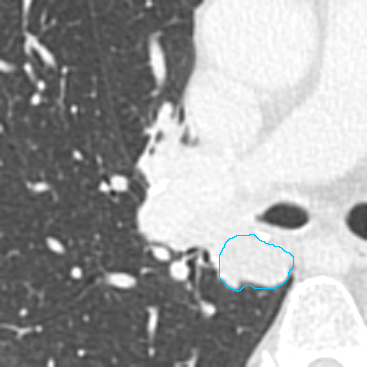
CT of the lungs, magnified axial slice, lung window (level -600, width 1600 HU).
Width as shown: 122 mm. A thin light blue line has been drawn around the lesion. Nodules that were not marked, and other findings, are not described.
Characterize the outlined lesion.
A solid mass is seen in the lung; it measures about 24 by 19 mm on this slice.